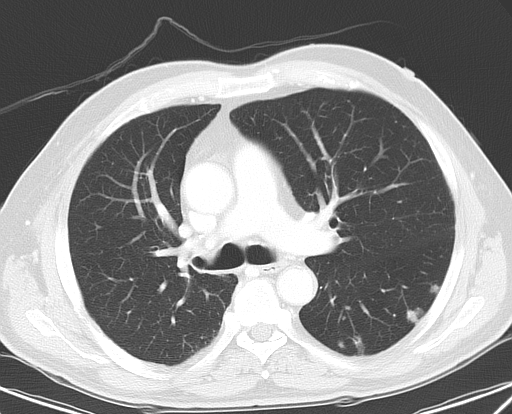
Chest CT with intravenous contrast, axial image, lung window (level -600, width 1500 HU).
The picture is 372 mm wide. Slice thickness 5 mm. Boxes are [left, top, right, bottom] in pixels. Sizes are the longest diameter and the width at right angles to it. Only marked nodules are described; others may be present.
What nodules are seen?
Three nodules are seen on this slice. (1) Nodule, 0.6 x 0.5 cm, in the left lung, posteriorly, peripheral, within [338, 342, 344, 348]. (2) 1.4 x 1.0 cm nodule in the left lung, posterior, within [407, 307, 424, 323]. (3) 0.8 x 0.6 cm nodule in the left lung, posteriorly, within [430, 285, 439, 294].